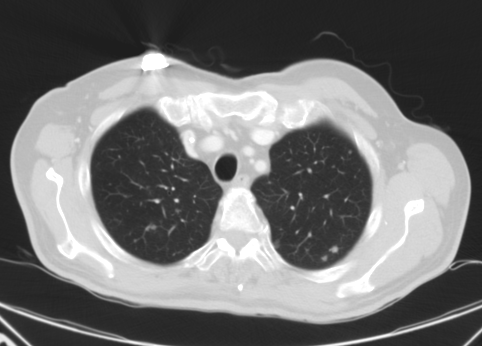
CT of the lungs, contrast-enhanced, seven axial slices from top to bottom, lung window.
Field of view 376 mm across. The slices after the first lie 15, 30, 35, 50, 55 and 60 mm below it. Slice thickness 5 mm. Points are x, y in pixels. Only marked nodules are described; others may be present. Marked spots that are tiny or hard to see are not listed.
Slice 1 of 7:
This slice shows five pulmonary nodules. (1) Nodule, 5 mm, in the upper zone of the right lung, posterior, away from the chest wall, at (152, 227). (2) 7 x 5 mm nodule in the left upper zone, posteriorly, abutting the mediastinal or hilar structures, at (276, 244). (3) 6 x 4 mm nodule in the left upper zone, posteriorly, peripheral, at (324, 258). (4) Nodule, 7 mm, in the left upper lung, posterior, subpleural, at (334, 250). (5) 3 mm nodule in the upper zone of the left lung, anteriorly, subpleural, at (350, 152).
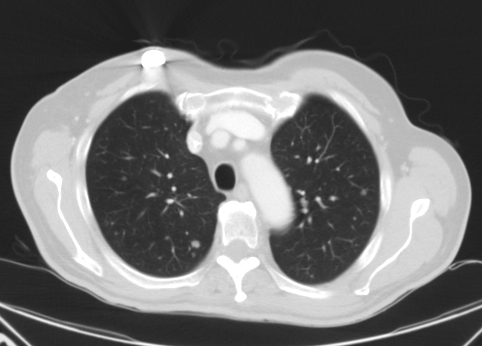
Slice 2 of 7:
There are four pulmonary nodules on this slice. (1) 5 mm nodule in the right upper lung, posteriorly, at (194, 255). (2) Nodule, 8 x 6 mm, in the upper zone of the right lung, posterior, at (195, 244). (3) Nodule, 9 x 6 mm, in the upper zone of the left lung, at (304, 201). (4) Nodule, 5 mm, in the upper zone of the left lung, at (363, 193).
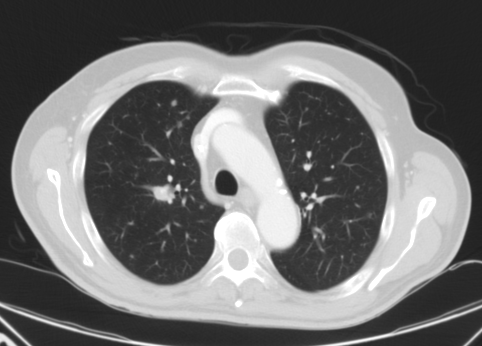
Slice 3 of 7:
At least five nodules are seen on this slice. (1) Nodule, 4 mm, in the right upper zone, posterior, peripheral, at (131, 256). (2) 18 x 15 mm solid nodule in the right upper lobe, surrounded by aerated lung, at (163, 193). (3) 6 mm nodule in the upper zone of the right lung, anteriorly, at (174, 103). (4) Nodule, 6 x 4 mm, in the upper zone of the right lung, anterior, at (178, 125). (5) 4 mm nodule in the left upper lung, surrounded by aerated lung, at (357, 187).
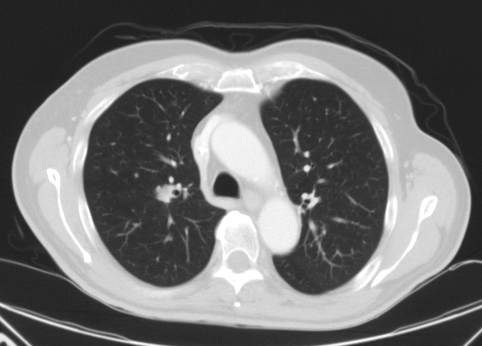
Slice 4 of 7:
This slice shows two pulmonary nodules. (1) Nodule, 4 mm, in the right upper lung, away from the chest wall, at (136, 175). (2) 17 x 14 mm solid nodule in the right upper lobe, away from the chest wall, at (164, 194).
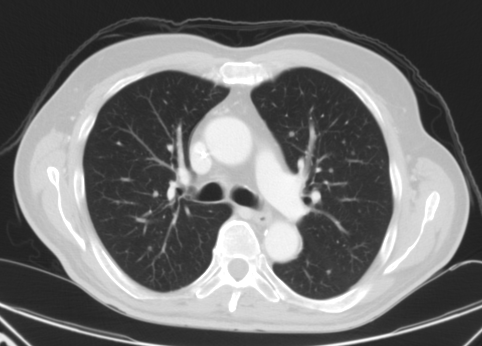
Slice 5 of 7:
Three nodules are seen on this slice. (1) Nodule, 4 mm, in the right lung, posterior, surrounded by aerated lung, at (149, 249). (2) 7 mm nodule in the right lung, surrounded by aerated lung, at (155, 194). (3) 5 x 3 mm nodule in the left lung, posteriorly, surrounded by aerated lung, at (329, 272).
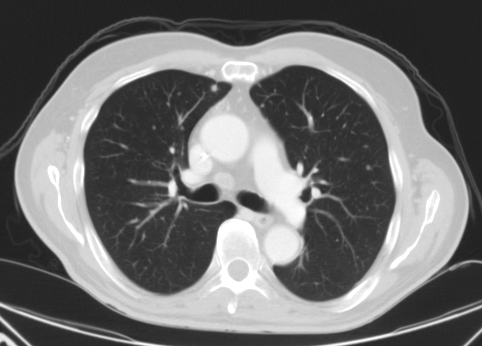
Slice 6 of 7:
This slice shows two pulmonary nodules. (1) Nodule, 6 mm, in the right mid lung, anterior, close to the pleura, at (214, 88). (2) Nodule, 4 mm, in the left mid lung, surrounded by aerated lung, at (368, 168).
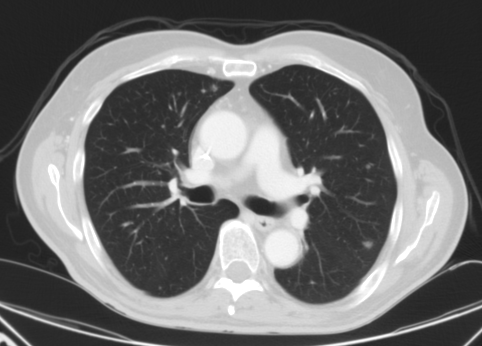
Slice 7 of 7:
Seven nodules are seen on this slice. (1) 4 mm nodule in the right mid zone, posteriorly, subpleural, at (160, 288). (2) Nodule, 3 mm, in the mid zone of the right lung, posterior, away from the chest wall, at (166, 258). (3) Nodule, 4 mm, in the mid zone of the right lung, anterior, surrounded by aerated lung, at (179, 94). (4) Nodule, 5 mm, in the mid zone of the right lung, anteriorly, at (203, 91). (5) 6 mm nodule in the right mid zone, anteriorly, close to the pleura, at (213, 87). (6) Nodule, 5 mm, in the left mid lung, away from the chest wall, at (367, 167). (7) Nodule, 9 x 7 mm, in the left mid lung, posterior, peripheral, at (369, 244).
Conclusion: Multiple pulmonary nodules in both lungs.